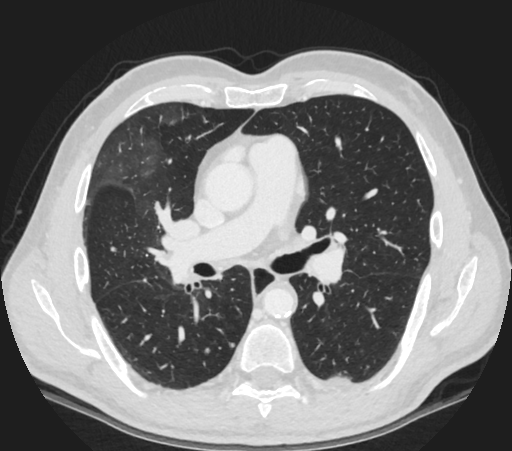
CT of the chest, contrast-enhanced, axial slice, lung window (level -450, width 1500 HU).
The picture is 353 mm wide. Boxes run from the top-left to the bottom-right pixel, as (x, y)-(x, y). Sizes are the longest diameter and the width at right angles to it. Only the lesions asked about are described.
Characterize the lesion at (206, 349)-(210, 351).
Lung nodule in the right mid lung, posterior, surrounded by aerated lung, about 3 mm.
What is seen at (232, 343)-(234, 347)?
Lung nodule in the right mid zone, posteriorly, about 3 mm.